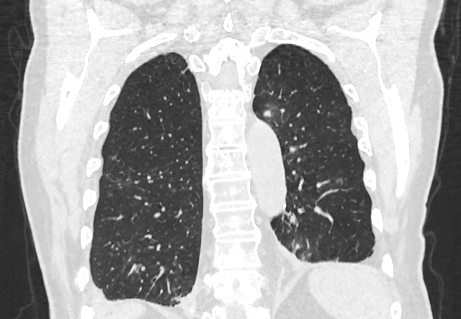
CT of the chest, non-contrast, coronal reformatted image, lung window settings.
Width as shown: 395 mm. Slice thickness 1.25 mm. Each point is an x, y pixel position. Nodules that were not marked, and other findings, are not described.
A nodule is seen in the left lung; it measures about 4 mm on this plane. Location on the image: (292, 148).